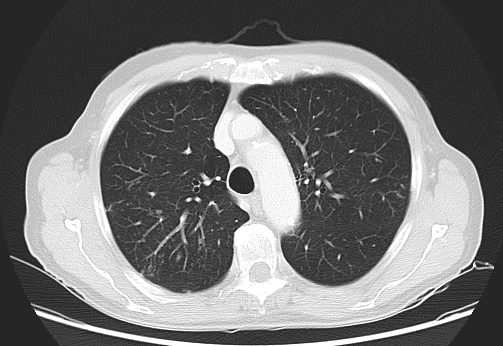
CT of the chest with intravenous contrast, axial image, lung window settings.
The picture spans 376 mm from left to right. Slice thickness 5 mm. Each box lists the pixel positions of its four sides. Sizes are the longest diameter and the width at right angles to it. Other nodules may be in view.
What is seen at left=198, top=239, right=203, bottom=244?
Nodule in the upper zone of the right lung, posteriorly, away from the chest wall, about 0.5 x 0.4 cm.
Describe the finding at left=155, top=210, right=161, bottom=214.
Nodule in the right upper lung, surrounded by aerated lung, about 0.5 x 0.4 cm.
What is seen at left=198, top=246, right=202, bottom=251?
Nodule in the upper zone of the right lung, posterior, surrounded by aerated lung, about 0.5 x 0.3 cm.